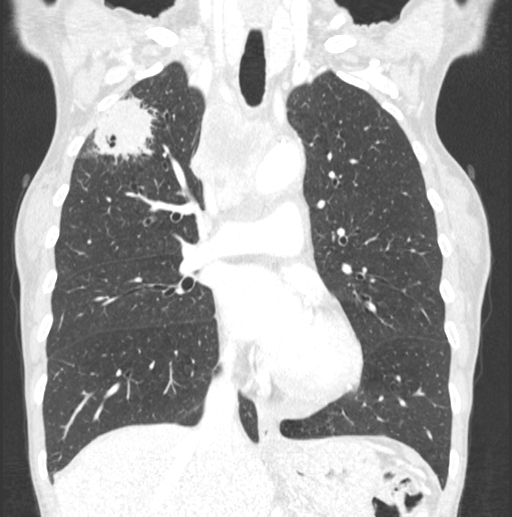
Thoracic CT, coronal reformatted image, lung window settings.
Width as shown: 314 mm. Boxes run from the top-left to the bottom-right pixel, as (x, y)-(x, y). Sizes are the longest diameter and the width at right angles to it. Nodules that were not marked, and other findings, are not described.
- Findings: There is a solid mass in the right upper lobe, measuring about 40 by 33 mm.
- Position: (95, 99)-(151, 159).
- Impression: Right upper lobe: solid mass, 40 mm.